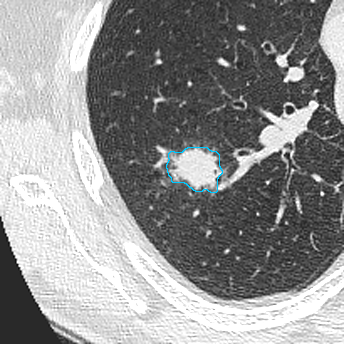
Thoracic CT, enlarged transverse slice, lung window.
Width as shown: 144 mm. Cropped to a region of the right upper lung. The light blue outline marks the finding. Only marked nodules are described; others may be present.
Solid lung mass in the upper zone of the right lung, about 24 x 20 mm. It is dense throughout, with no ground-glass part.